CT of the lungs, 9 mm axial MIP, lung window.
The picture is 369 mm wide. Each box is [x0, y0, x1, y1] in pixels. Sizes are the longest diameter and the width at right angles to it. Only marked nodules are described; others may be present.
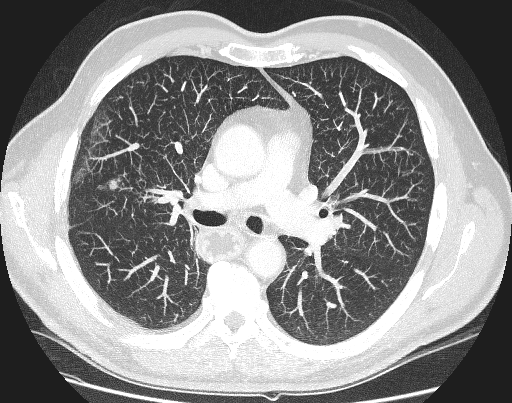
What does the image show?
There is a lung nodule in the right lung, measuring about 13 x 9 mm.
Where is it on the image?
Position: [106, 175, 122, 191].